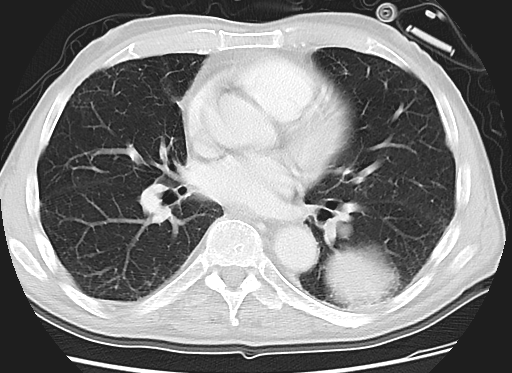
CT of the chest, contrast-enhanced, series of seven axial images, cranial to caudal, lung window.
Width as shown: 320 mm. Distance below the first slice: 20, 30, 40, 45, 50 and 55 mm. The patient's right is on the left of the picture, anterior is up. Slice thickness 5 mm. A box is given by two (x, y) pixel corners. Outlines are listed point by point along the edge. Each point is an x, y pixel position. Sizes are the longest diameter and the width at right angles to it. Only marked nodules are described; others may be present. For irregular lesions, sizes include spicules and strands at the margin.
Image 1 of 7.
There is a solid mass in the left lower lobe, posterior, measuring about 50 x 40 mm. It lies within (321, 244)-(400, 305).
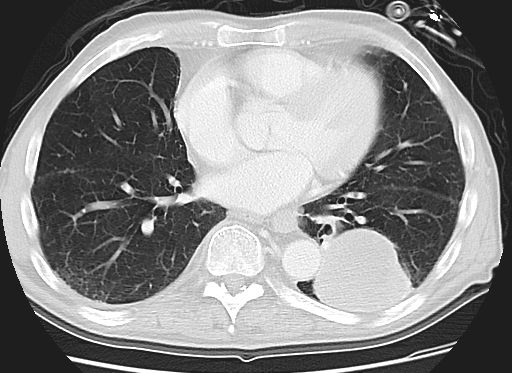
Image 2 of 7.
A solid mass is seen in the left lower lobe, posterior; it measures about 62 x 52 mm on this slice. Location on the image: (313, 230)-(412, 311).
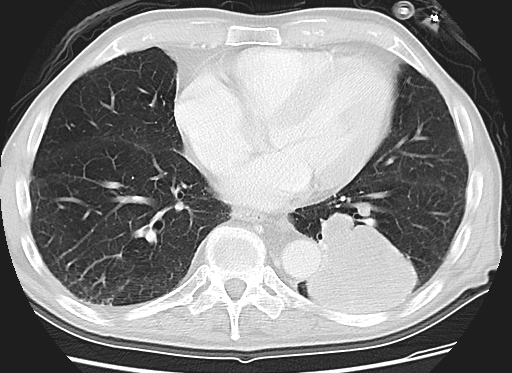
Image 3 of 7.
Two lesions are seen on this slice. (1) 71 x 62 mm solid mass in the left lower lobe, posterior, within (307, 214)-(417, 313). (2) Pulmonary nodule, 11 x 8 mm, in the lower zone of the left lung, surrounded by aerated lung, within (356, 204)-(371, 215).
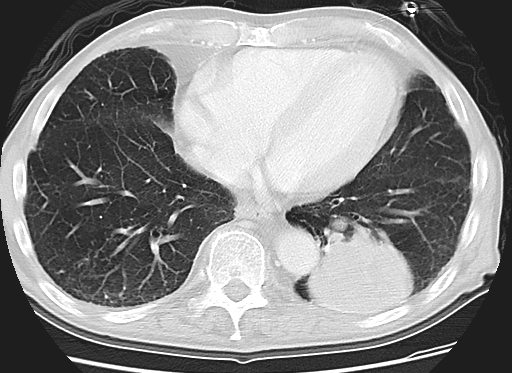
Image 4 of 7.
A solid mass is seen in the left lower lobe, posterior; it measures about 68 x 58 mm on this slice. Its bounding box is (307, 217)-(414, 313).
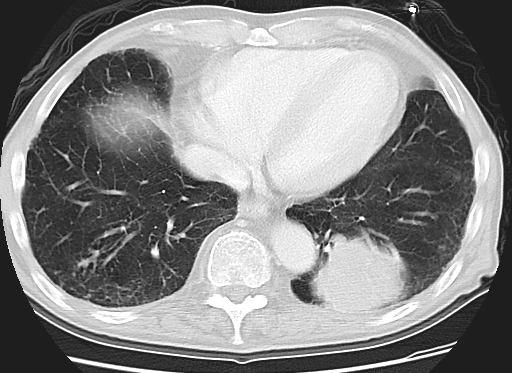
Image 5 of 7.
This slice shows at least two lesions. (1) 15 x 8 mm irregular nodule or cluster of touching nodules in the right lower zone, posteriorly, abutting the pleura, within (80, 250)-(99, 269). (2) 62 x 54 mm solid mass in the left lower lobe, posteriorly, within (309, 234)-(404, 311).
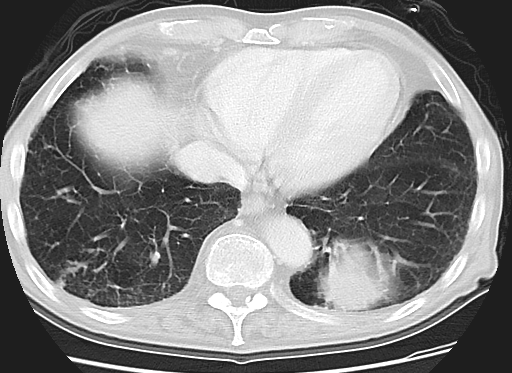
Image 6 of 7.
This slice shows at least three lesions. (1) Irregular nodule or cluster of touching nodules, 21 x 11 mm, in the lower zone of the right lung, posterior, against the costal pleura, outline (81, 263) (77, 263) (71, 269) (65, 269) (61, 271) (54, 281) (55, 280) (63, 288) (65, 288) (67, 286) (65, 281) (66, 274) (68, 272) (76, 273) (81, 266). (2) Pulmonary nodule, 9 x 5 mm, in the right lower zone, posteriorly, away from the chest wall, within (151, 253)-(157, 266). (3) 58 x 47 mm solid mass in the left lower lobe, posteriorly, within (315, 238)-(400, 310).
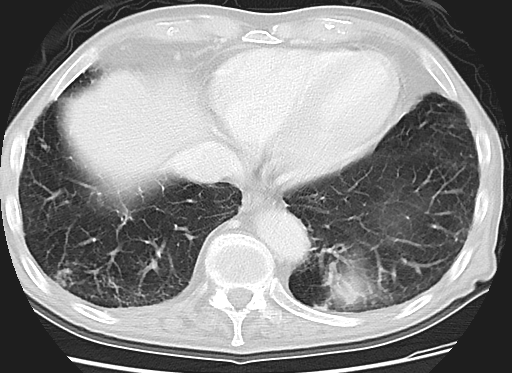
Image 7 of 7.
At least three lesions are seen on this slice. (1) 6 x 4 mm pulmonary nodule in the lower zone of the right lung, subpleural, within (41, 143)-(48, 152). (2) Irregular nodule or cluster of touching nodules, 12 x 10 mm, in the lower zone of the right lung, posterior, in contact with the chest wall pleura, within (54, 268)-(72, 286). (3) 42 x 34 mm irregular mass or group of merging nodules in the left lower lobe, posterior, within (312, 257)-(376, 310).
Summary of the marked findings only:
These slices show multiple lesions in both lungs.